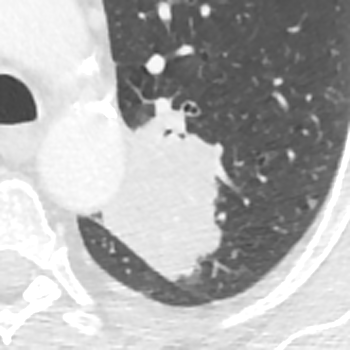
CT of the lungs, transverse slice, magnified, lung window (level -600, width 1600 HU).
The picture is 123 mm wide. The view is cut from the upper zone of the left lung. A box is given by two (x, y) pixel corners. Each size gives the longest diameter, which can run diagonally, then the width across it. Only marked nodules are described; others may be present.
This slice shows a solid mass of about 59 by 41 mm in the left upper lung, abutting the mediastinal or hilar structures. It is dense throughout, with no ground-glass part. It lies within (104, 112)-(220, 279).